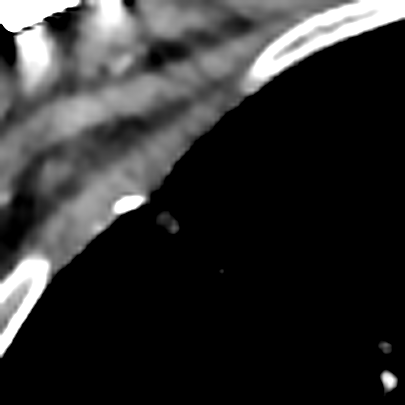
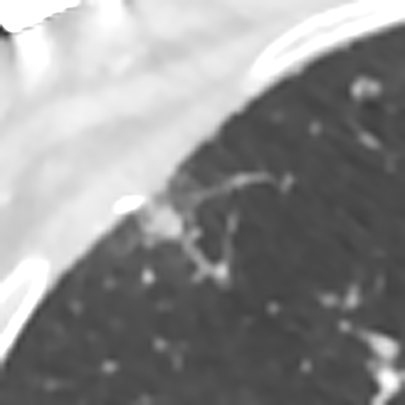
Thoracic CT, enlarged axial slice, mediastinal window, then lung window.
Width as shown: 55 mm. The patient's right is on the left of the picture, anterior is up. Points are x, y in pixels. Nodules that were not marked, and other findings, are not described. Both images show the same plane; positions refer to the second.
Findings: Nodule in the lung, in contact with the chest wall pleura, about 0.5 x 0.4 cm. Position: (167, 223).
Conclusion: 0.5 cm nodule in the lung.